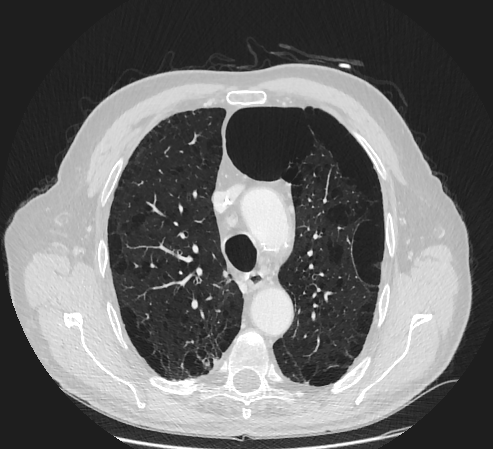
CT of the chest, axial image, lung window (level -450, width 1500 HU).
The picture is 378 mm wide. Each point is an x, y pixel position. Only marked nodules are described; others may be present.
FINDINGS: Two nodules are seen on this slice. (1) Pulmonary nodule, 5 by 3 mm, in the right upper lung, at (225, 273). (2) 4 mm pulmonary nodule in the right upper zone, at (229, 281).
Conclusion: Multiple pulmonary nodules in the right lung, up to 5 mm here.